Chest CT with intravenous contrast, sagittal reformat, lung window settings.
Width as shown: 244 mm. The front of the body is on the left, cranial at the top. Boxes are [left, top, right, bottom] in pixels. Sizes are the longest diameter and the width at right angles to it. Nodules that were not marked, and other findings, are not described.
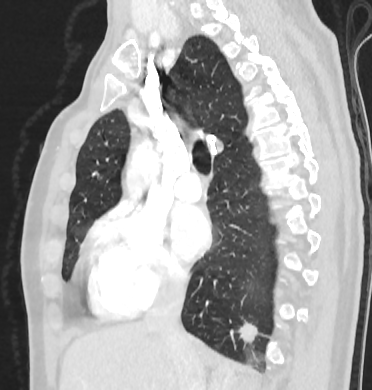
This plane shows a solid nodule of about 14 x 13 mm in the basal zone, posteriorly. It is of uniform soft-tissue density and hides the vessels within it. Position: [240, 323, 257, 341].